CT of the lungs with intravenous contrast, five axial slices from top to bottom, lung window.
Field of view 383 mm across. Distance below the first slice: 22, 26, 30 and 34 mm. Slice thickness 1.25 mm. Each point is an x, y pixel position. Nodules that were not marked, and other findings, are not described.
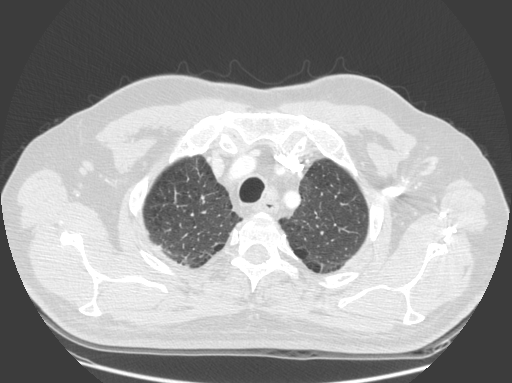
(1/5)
No nodule is marked on this slice.
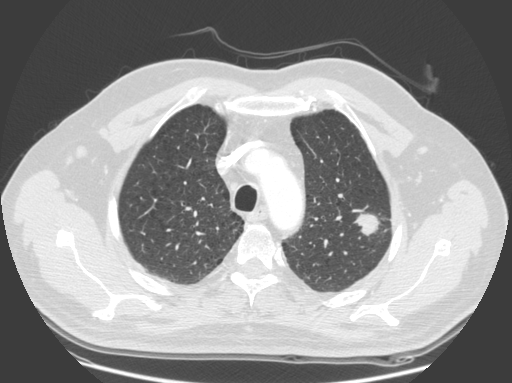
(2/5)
There is a solid lung mass in the left upper lung, measuring about 1.6 x 1.5 cm. This slice passes near its upper edge. It lies at (369, 222).
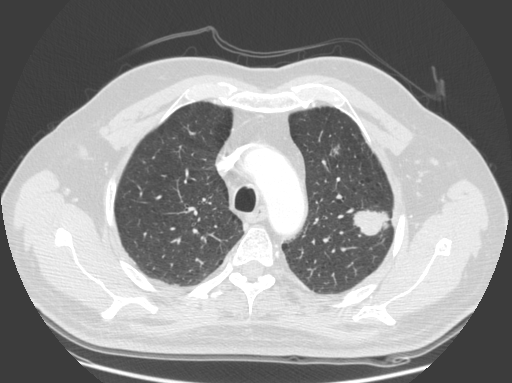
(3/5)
This slice shows a solid lung mass of about 2.6 x 1.8 cm in the left upper lung. Location on the image: (370, 223).
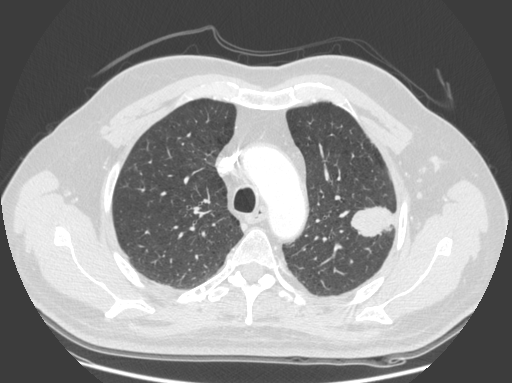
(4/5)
A solid lung mass is seen in the left upper lung; it measures about 3.5 x 2.1 cm on this slice. Position: (370, 222).
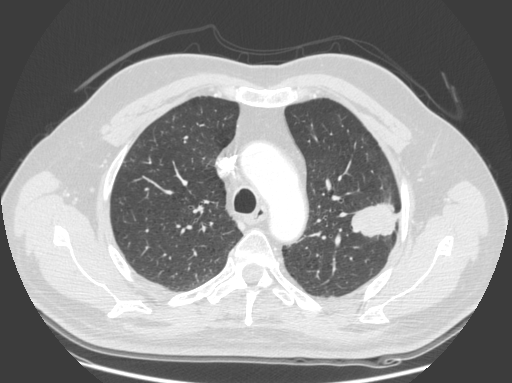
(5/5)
Solid lung mass in the left upper zone, about 3.7 x 2.4 cm. Location on the image: (374, 220).
IMPRESSION: Solid lung mass in the left upper zone, up to 3.7 cm on these images.